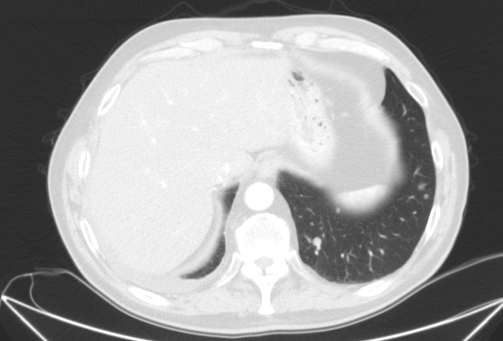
CT of the lungs, contrast-enhanced, axial image, lung window (level -550, width 1400 HU).
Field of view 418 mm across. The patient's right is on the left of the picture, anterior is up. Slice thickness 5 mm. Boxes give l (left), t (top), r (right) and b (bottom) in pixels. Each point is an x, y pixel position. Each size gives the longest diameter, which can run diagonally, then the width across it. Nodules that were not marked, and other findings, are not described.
On this image: There are four pulmonary nodules on this slice. (1) Nodule, 16 x 9 mm, in the left basal zone, posteriorly, surrounded by aerated lung, within l=313, t=237, r=321, b=255. (2) 5 mm nodule in the left basal zone, at (338, 211). (3) Nodule, 5 mm, in the left basal lung, at (420, 185). (4) 5 mm nodule in the left basal lung, at (426, 196).
Conclusion: Four pulmonary nodules in the left lung, the largest 16 mm on this slice.